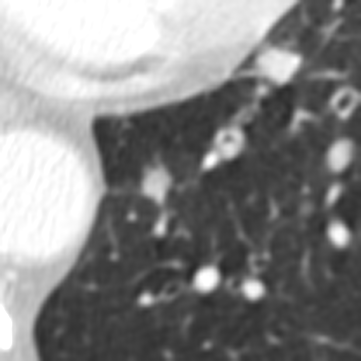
CT of the chest, targeted axial slice, lung window.
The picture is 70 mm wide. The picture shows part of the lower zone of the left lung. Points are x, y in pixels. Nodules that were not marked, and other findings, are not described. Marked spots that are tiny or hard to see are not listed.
Description: At least four nodules are seen on this slice. (1) 0.6 x 0.6 cm solid lung nodule in the left lower zone, at (157, 188). (2) 0.7 x 0.5 cm lung nodule in the left lung, away from the chest wall, at (232, 140). (3) 1.2 x 0.9 cm lung nodule in the left lung, at (278, 66). (4) Lung nodule, 0.6 x 0.5 cm, in the left lung, surrounded by aerated lung, at (338, 159).
IMPRESSION: Multiple pulmonary nodules, up to 1.2 cm here.